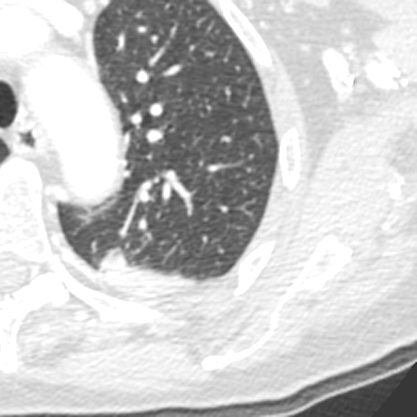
CT of the chest, series of seven magnified axial images, cranial to caudal, lung window.
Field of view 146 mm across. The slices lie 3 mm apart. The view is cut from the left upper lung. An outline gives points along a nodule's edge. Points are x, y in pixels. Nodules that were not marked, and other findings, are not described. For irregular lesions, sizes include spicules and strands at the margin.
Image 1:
This slice shows a group of merging nodules or irregular mass of about 3.4 x 1.4 cm in the upper zone of the left lung. This slice passes near its upper edge. Outline: (99, 267) (112, 285) (142, 297) (174, 293) (194, 285) (193, 282) (181, 277) (160, 275) (127, 265) (117, 251) (107, 255).
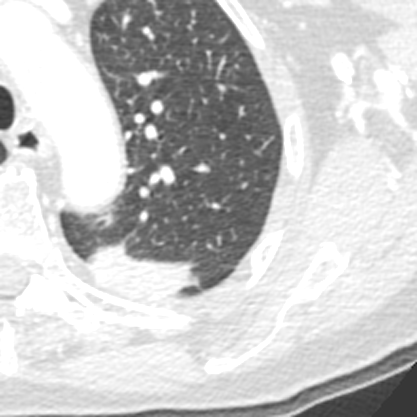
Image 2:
This slice shows a solid lung mass of about 3.9 x 1.9 cm in the left upper zone. It is of uniform soft-tissue density and hides the vessels within it. Its outline runs through (87, 265) (95, 278) (97, 289) (137, 302) (156, 302) (194, 289) (194, 281) (189, 277) (189, 265) (134, 260) (124, 252) (124, 245) (99, 252).
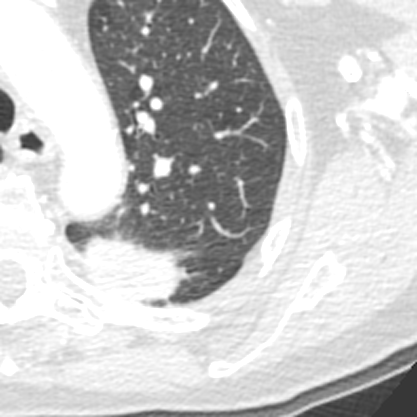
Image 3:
There is a solid lung mass in the left upper zone, measuring about 3.8 x 2.1 cm. Outline: (83, 252) (83, 265) (89, 281) (107, 295) (127, 302) (170, 298) (179, 283) (187, 276) (178, 267) (171, 252) (152, 252) (146, 248) (109, 241) (103, 237) (91, 239).
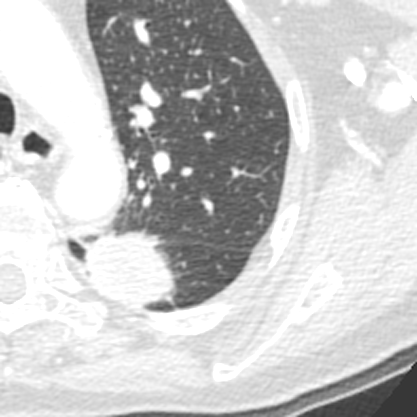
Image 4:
A solid lung mass is seen in the left upper zone; it measures about 3.3 x 2.7 cm on this slice. Outline: (87, 249) (85, 271) (100, 294) (124, 306) (142, 308) (149, 302) (158, 302) (173, 287) (173, 277) (156, 250) (156, 237) (144, 233) (115, 237) (112, 232) (95, 239).
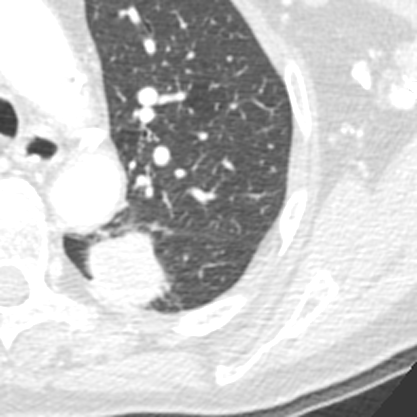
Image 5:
There is a solid lung mass in the left upper lung, measuring about 3.2 x 3.0 cm. Its outline runs through (148, 235) (130, 231) (122, 237) (95, 243) (89, 249) (89, 266) (93, 277) (85, 284) (93, 298) (103, 308) (137, 310) (154, 298) (162, 296) (162, 293) (169, 289).
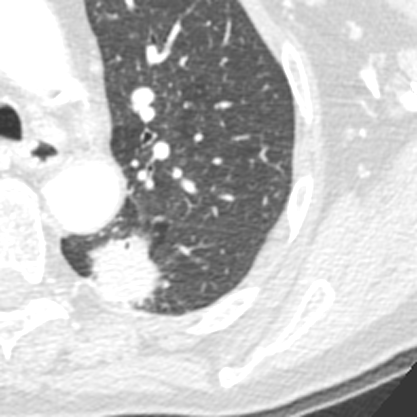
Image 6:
There is a solid nodule in the left upper lung, measuring about 2.7 x 2.5 cm. Outline: (135, 235) (123, 241) (111, 240) (103, 248) (91, 253) (96, 277) (93, 289) (104, 302) (124, 310) (131, 310) (137, 304) (143, 306) (152, 297) (160, 277) (149, 257) (147, 243).
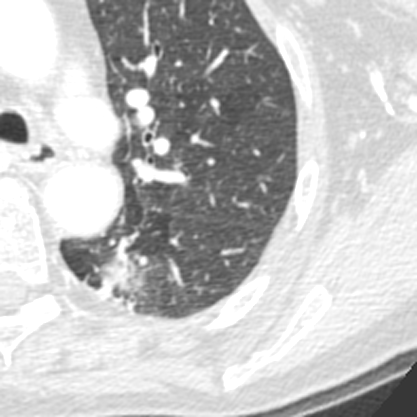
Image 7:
This slice shows a solid nodule of about 1.7 x 1.6 cm in the left upper lung. It is larger on the slices above. Outline: (101, 265) (100, 289) (110, 297) (117, 292) (129, 293) (133, 289) (142, 289) (145, 285) (145, 272) (126, 256) (114, 256).
IMPRESSION: Solid lung mass in the upper zone of the left lung. It has a volume of about 9.5 mL and a craniocaudal extent of 21 mm.